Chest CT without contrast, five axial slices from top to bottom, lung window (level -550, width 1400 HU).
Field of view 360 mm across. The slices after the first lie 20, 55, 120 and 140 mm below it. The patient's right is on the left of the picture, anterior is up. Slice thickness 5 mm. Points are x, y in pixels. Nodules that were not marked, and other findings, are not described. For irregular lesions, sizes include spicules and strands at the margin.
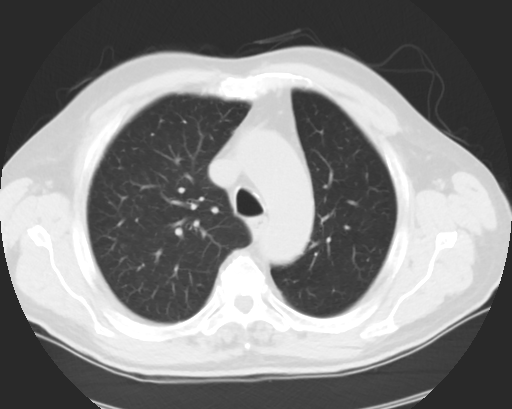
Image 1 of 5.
No marked nodule on this slice.
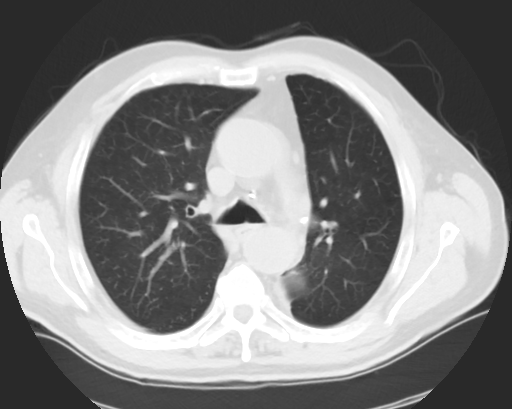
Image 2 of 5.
A solid mass is seen in the left lung, posterior; it measures about 33 x 22 mm on this slice. Position: (292, 286).
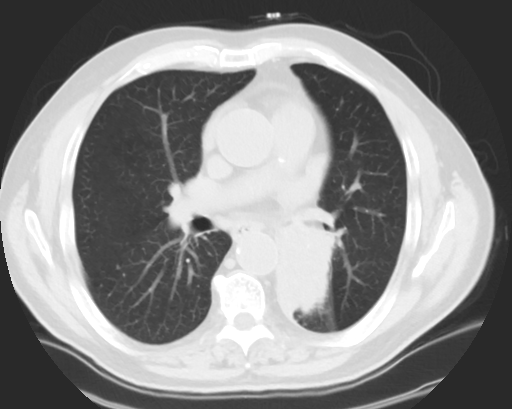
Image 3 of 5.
There are two pulmonary lesions on this slice. (1) 5 mm nodule in the mid zone of the right lung, away from the chest wall, at (118, 268). (2) 73 x 46 mm solid mass in the left lung, posteriorly, at (306, 250).
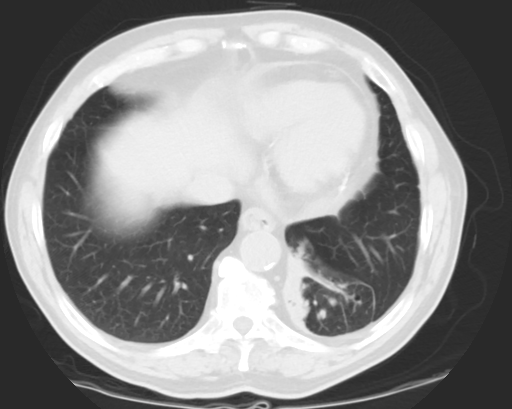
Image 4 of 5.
A solid mass is seen in the left lung, posteriorly; it measures about 72 x 48 mm on this slice. Position: (298, 267).
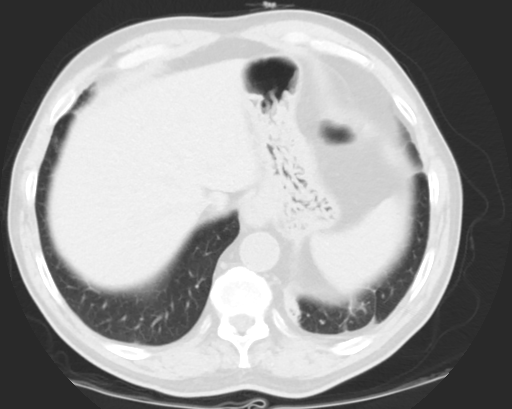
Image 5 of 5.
This slice shows a solid mass of about 30 x 11 mm in the left lung, posterior. Position: (291, 294).
Conclusion: These slices show two lesions, one in each lung.